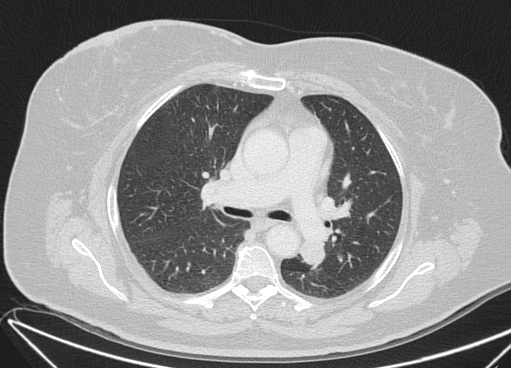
CT of the chest with intravenous contrast, transverse slice, lung window (level -450, width 1500 HU).
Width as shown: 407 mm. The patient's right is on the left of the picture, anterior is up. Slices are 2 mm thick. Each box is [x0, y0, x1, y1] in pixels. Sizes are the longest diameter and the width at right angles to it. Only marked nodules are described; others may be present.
{"findings": "A solid nodule is seen in the left lung, posterior; it measures about 23 by 21 mm on this slice.", "position": "[299, 242, 326, 264]."}